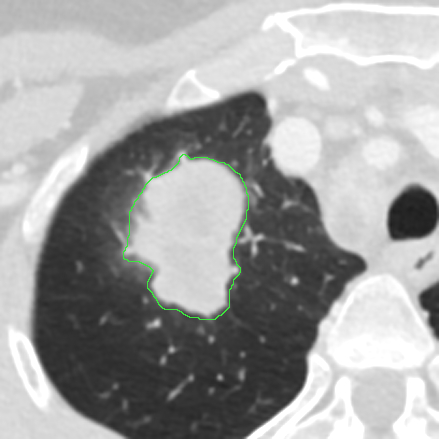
CT of the lungs, magnified axial slice, lung window (level -450, width 1500 HU).
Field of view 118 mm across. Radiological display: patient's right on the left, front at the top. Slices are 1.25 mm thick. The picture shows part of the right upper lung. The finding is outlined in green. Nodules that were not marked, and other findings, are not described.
Findings: Solid lung mass in the upper zone of the right lung, about 44 x 35 mm.